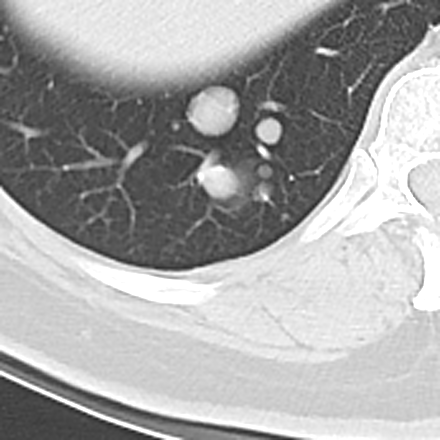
CT of the chest, series of five magnified axial images, cranial to caudal, lung window (level -600, width 1600 HU).
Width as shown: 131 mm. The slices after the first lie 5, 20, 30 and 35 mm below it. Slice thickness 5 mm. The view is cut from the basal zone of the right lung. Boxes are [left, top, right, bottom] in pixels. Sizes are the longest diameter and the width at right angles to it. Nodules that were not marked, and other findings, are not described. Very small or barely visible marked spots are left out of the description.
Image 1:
This slice shows three pulmonary nodules. (1) 17 x 16 mm nodule in the right lung, within [183, 86, 238, 136]. (2) Solid nodule, 12 x 8 mm, in the basal zone of the right lung, within [203, 170, 238, 195]. (3) 8 mm nodule in the right lung, surrounded by aerated lung, within [259, 122, 279, 148].
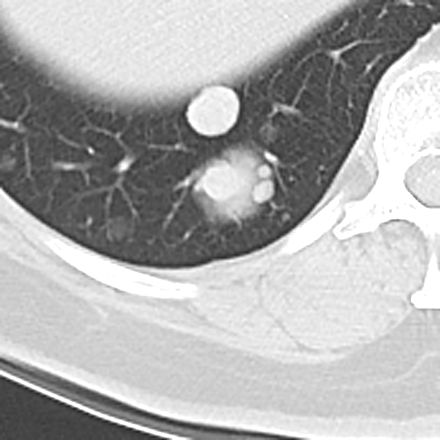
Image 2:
At least two nodules are seen on this slice. (1) Nodule, 16 x 14 mm, in the right lung, within [188, 89, 236, 139]. (2) Solid nodule, 25 x 23 mm, in the right basal lung, within [191, 148, 274, 223].
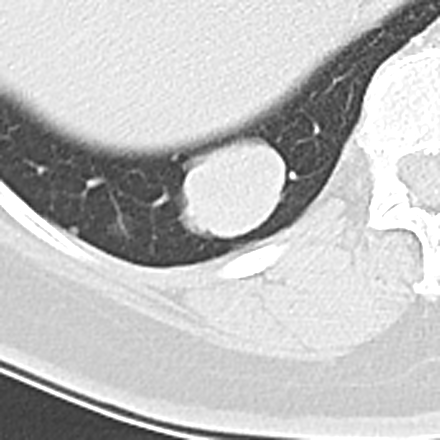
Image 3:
There are two pulmonary lesions on this slice. (1) Nodule, 5 mm, in the right lung, in contact with the chest wall pleura, within [69, 225, 82, 236]. (2) Solid lung mass, 36 x 27 mm, in the right basal lung, peripheral, within [178, 140, 286, 238].
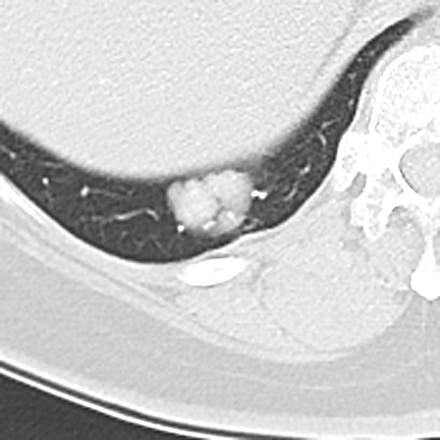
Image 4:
Solid nodule in the basal zone of the right lung, about 26 x 19 mm. Its bounding box is [170, 173, 251, 238].
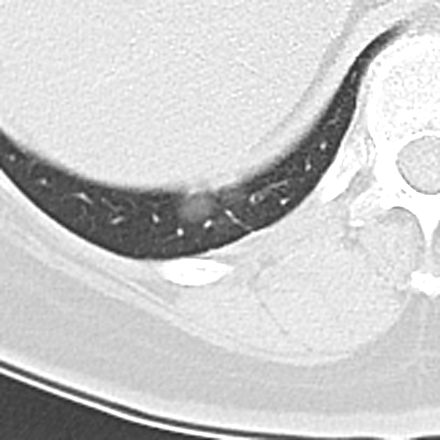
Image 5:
A solid nodule is seen in the right basal zone; it measures about 13 x 8 mm on this slice. Position: [178, 196, 218, 223].
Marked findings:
These slices show multiple lesions in the right lung.